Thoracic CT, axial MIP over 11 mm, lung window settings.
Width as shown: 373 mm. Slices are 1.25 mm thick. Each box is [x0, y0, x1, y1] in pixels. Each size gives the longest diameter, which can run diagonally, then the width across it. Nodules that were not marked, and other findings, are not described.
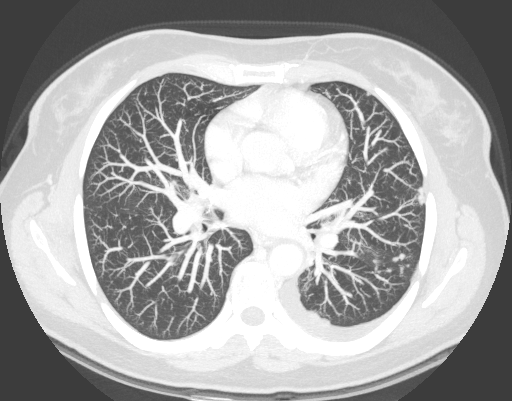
There are two pulmonary nodules on this projection. (1) Lung nodule, 11 x 6 mm, in the left lung, posterior, within [392, 253, 406, 262]. (2) Solid lung nodule, 14 x 7 mm, in the left lung, within [417, 185, 425, 204].